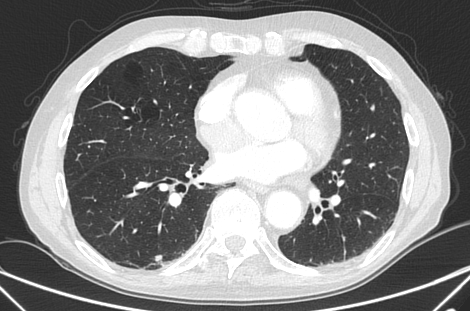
CT of the lungs with intravenous contrast, axial slice, lung window settings.
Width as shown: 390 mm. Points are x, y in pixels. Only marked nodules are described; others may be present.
{"findings": "A solid pulmonary nodule is seen in the right lung, posteriorly; it measures about 7 mm on this slice.", "position": "(159, 258)."}